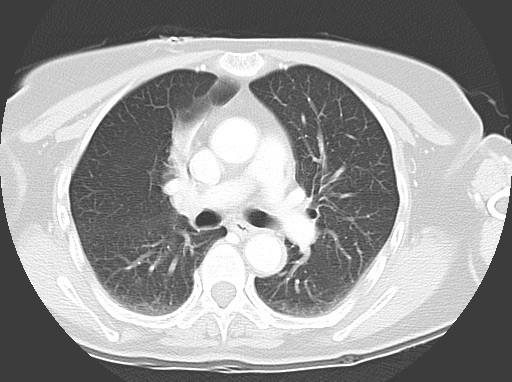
Thoracic CT, axial image, lung window settings.
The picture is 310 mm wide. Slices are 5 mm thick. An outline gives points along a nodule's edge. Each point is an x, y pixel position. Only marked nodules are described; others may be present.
Description: There is a solid lung mass in the right lung, measuring about 19 by 14 mm. Its outline runs through 173,196 172,203 177,210 185,215 193,216 200,212 200,205 194,193 181,193.